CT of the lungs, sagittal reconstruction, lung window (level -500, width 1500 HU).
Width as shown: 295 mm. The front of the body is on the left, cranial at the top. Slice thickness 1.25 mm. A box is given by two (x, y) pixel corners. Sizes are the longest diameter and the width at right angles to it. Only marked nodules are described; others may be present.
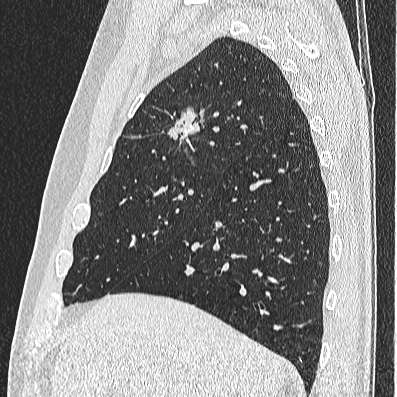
On this image: A solid nodule is seen in the upper lung; it measures about 27 by 20 mm on this plane. Its bounding box is (168, 108)-(200, 139).